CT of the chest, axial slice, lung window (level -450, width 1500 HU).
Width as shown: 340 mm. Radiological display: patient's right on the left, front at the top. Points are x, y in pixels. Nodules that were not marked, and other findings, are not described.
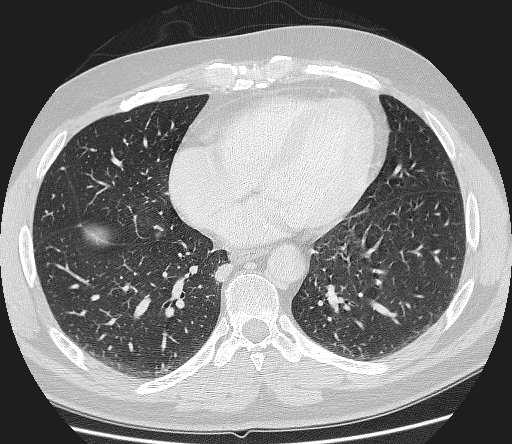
FINDINGS: This slice shows a solid lung nodule of about 1.4 x 0.8 cm in the right lower zone. It is of uniform soft-tissue density and hides the vessels within it. It lies at (224, 271).